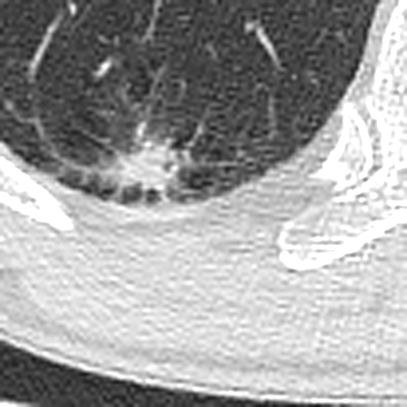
Thoracic CT, transverse slice, magnified, lung window.
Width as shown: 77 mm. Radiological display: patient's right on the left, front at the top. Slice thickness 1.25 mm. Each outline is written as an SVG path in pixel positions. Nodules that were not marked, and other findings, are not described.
Solid nodule in the lung, about 12 by 9 mm. Outline: M176 155L166 146H149L143 154L120 159L122 167L117 172L125 175L127 188L143 182L150 189H161L171 181Z.